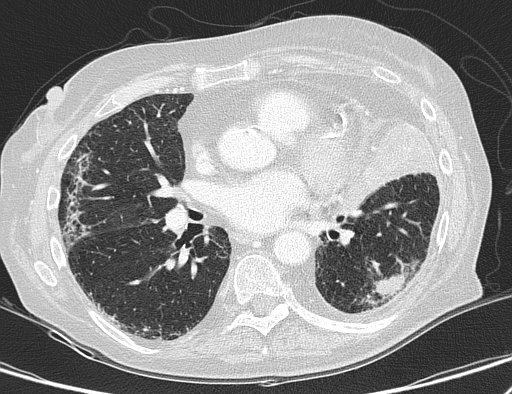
CT of the lungs with intravenous contrast, four axial slices from top to bottom, lung window.
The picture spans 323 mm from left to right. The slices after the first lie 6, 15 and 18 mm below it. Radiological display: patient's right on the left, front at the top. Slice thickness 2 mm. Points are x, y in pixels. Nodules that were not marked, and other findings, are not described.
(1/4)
Solid lung nodule in the left lung, posteriorly, about 2.0 x 1.1 cm. Position: (385, 286).
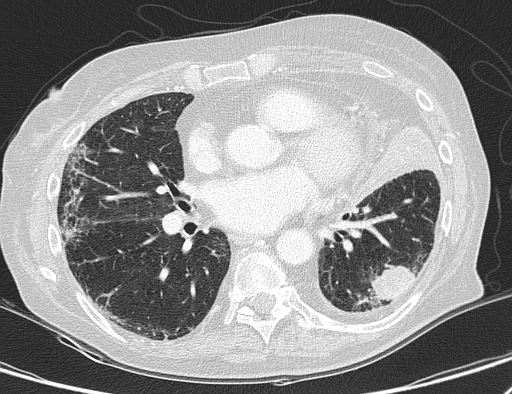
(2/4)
The lung nodule measures about 2.8 x 2.0 cm here. It is of uniform soft-tissue density and hides the vessels within it. Position: (395, 281).
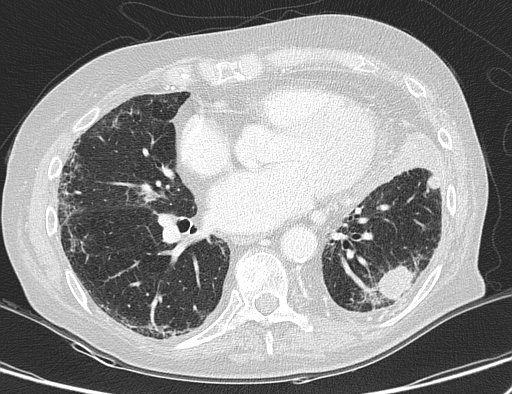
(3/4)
It measures about 2.3 x 1.8 cm on this slice. Location on the image: (396, 283).
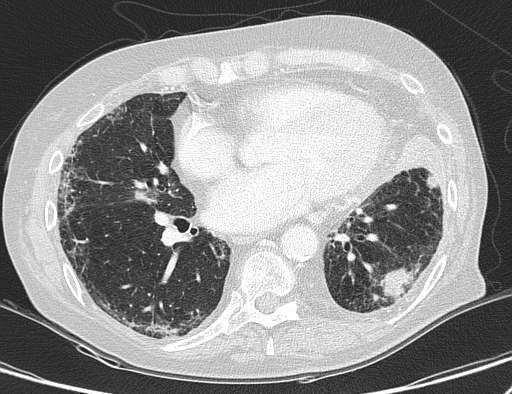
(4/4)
It measures about 2.1 x 1.6 cm on this slice. Location on the image: (395, 280).
Summary: Solid lung nodule in the left lung, up to 2.8 cm on these images.